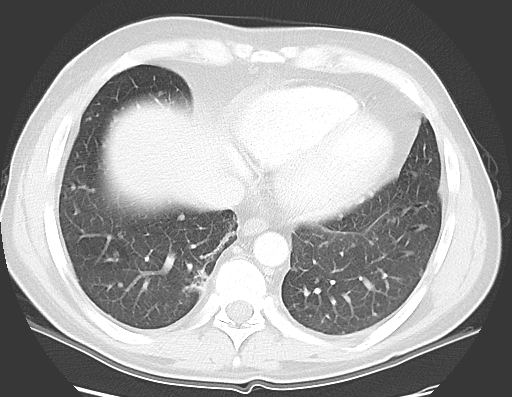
Chest CT with intravenous contrast, seven axial slices from top to bottom, lung window settings.
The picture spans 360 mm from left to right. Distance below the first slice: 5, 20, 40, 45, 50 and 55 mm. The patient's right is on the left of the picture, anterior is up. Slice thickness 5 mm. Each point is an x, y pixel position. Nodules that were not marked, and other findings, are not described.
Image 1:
There are three pulmonary nodules on this slice. (1) 4 mm nodule in the basal zone of the right lung, posteriorly, away from the chest wall, at (120, 285). (2) Nodule, 5 mm, in the basal zone of the right lung, anterior, at (161, 93). (3) 6 mm nodule in the right basal zone, at (180, 218).
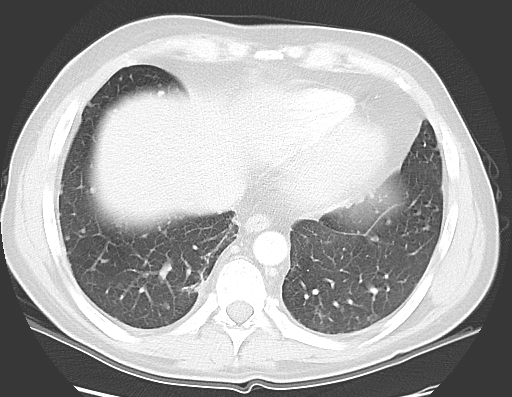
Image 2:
Nine nodules are seen on this slice. (1) Nodule, 8 by 4 mm, in the basal zone of the right lung, in contact with the chest wall pleura, at (62, 188). (2) Nodule, 5 mm, in the right basal zone, against the costal pleura, at (68, 237). (3) 5 mm nodule in the basal zone of the right lung, at (83, 230). (4) 7 by 5 mm nodule in the right basal lung, at (93, 189). (5) Nodule, 6 mm, in the right basal lung, posterior, away from the chest wall, at (147, 273). (6) 4 mm nodule in the basal zone of the right lung, anteriorly, at (160, 84). (7) Nodule, 7 by 5 mm, in the right basal zone, posteriorly, at (167, 305). (8) 6 mm nodule in the left basal zone, surrounded by aerated lung, at (376, 238). (9) Nodule, 5 mm, in the left basal zone, away from the chest wall, at (388, 223).
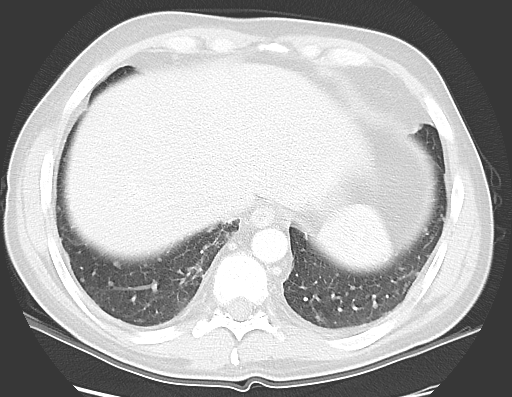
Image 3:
Eight nodules are seen on this slice. (1) 4 mm nodule in the basal zone of the right lung, posterior, at (81, 279). (2) Nodule, 5 mm, in the basal zone of the right lung, posterior, surrounded by aerated lung, at (111, 283). (3) Nodule, 7 by 4 mm, in the basal zone of the right lung, posterior, at (117, 264). (4) 4 mm nodule in the right basal lung, posteriorly, at (159, 259). (5) 3 mm nodule in the left basal lung, posterior, at (337, 274). (6) 4 mm nodule in the basal zone of the left lung, posterior, surrounded by aerated lung, at (347, 294). (7) 3 mm nodule in the basal zone of the left lung, posterior, away from the chest wall, at (352, 287). (8) 4 mm nodule in the basal zone of the left lung, posterior, subpleural, at (374, 306).
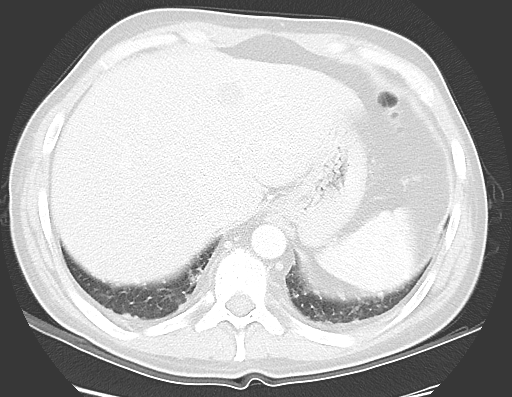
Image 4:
At least two nodules are seen on this slice. (1) 13 by 4 mm irregular nodule or cluster of touching nodules in the right basal zone, posteriorly, in contact with the chest wall pleura, at (126, 315). (2) 9 by 7 mm nodule in the right basal lung, at (193, 279).
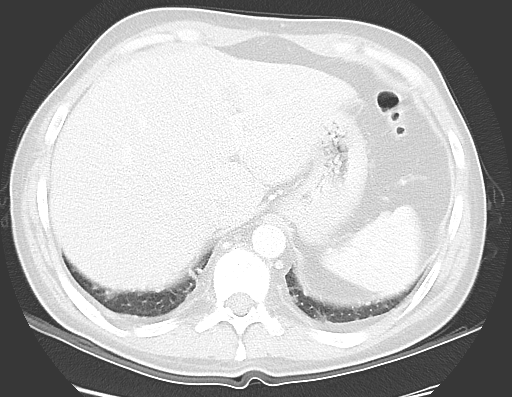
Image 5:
This slice shows at least five nodules. (1) Nodule, 5 by 3 mm, in the basal zone of the right lung, at (94, 287). (2) Nodule, 8 mm, in the right basal lung, at (110, 294). (3) Cluster of touching nodules or irregular nodule, 11 by 9 mm, in the right basal lung, at (192, 273). (4) 7 mm nodule in the left basal zone, at (294, 298). (5) 12 by 6 mm nodule in the basal zone of the left lung, against the costal pleura, at (321, 317).
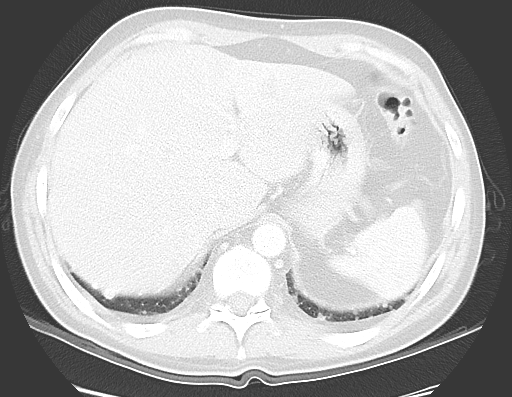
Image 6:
At least eight nodules are seen on this slice. (1) Nodule, 5 mm, in the right basal zone, at (94, 287). (2) 9 by 7 mm nodule in the right basal zone, at (107, 295). (3) 4 mm nodule in the basal zone of the right lung, at (144, 311). (4) 10 by 6 mm cluster of touching nodules or irregular nodule in the left basal lung, at (294, 299). (5) 13 by 6 mm irregular nodule or cluster of touching nodules in the basal zone of the left lung, against the costal pleura, at (321, 317). (6) Nodule, 5 mm, in the left basal zone, at (355, 312). (7) 3 mm nodule in the left basal zone, against the costal pleura, at (356, 319). (8) 6 by 4 mm irregular nodule or cluster of touching nodules in the left basal zone, at (384, 305).
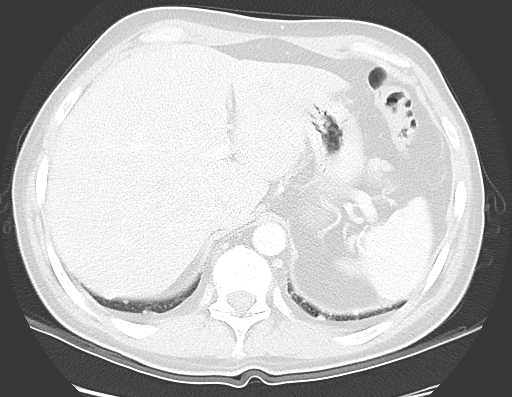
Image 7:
This slice shows three pulmonary nodules. (1) Nodule, 5 mm, in the basal zone of the right lung, at (126, 301). (2) 11 by 3 mm nodule in the right basal lung, in contact with the chest wall pleura, at (145, 313). (3) 7 by 4 mm nodule in the left basal lung, at (321, 318).
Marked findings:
These slices show multiple nodules in both lungs.